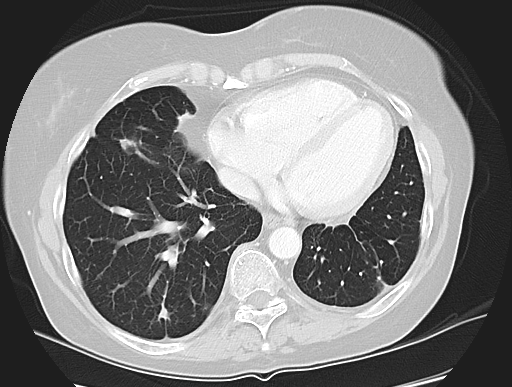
Chest CT with intravenous contrast, an overview slice, then enlarged views.
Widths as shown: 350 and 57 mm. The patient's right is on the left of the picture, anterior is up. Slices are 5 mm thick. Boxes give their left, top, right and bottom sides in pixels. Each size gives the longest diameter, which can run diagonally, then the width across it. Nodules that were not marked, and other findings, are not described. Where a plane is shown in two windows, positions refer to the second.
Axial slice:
There is a nodule in the right lower zone, anteriorly, surrounded by aerated lung, measuring about 1.1 x 0.8 cm. Position: left=121, top=139, right=135, bottom=149.
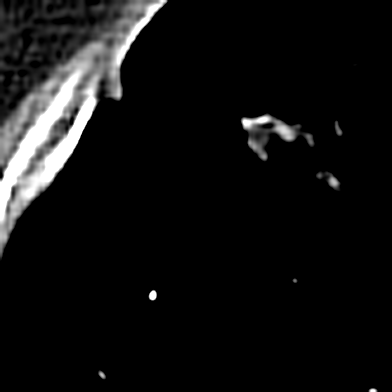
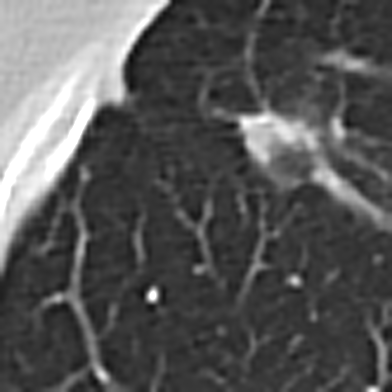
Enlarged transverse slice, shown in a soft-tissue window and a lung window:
A nodule is seen in the lung, surrounded by aerated lung; it measures about 1.1 x 0.8 cm on this slice. Location on the image: left=246, top=113, right=315, bottom=163.
Summary: Nodule in the right lower lung, up to 1.1 cm on these images.